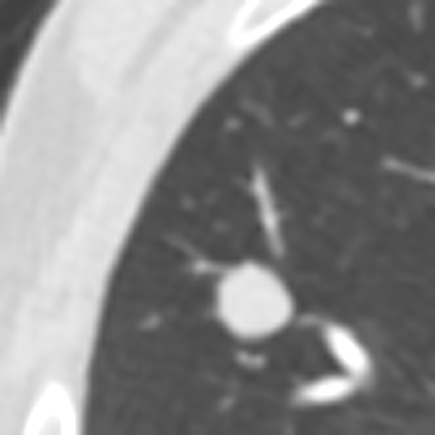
CT of the chest, axial slice, magnified, lung window settings.
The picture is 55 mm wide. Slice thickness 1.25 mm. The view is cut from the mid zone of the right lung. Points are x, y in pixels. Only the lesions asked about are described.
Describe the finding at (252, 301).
Rounded solid lung nodule in the mid zone of the right lung, about 1.0 x 0.9 cm.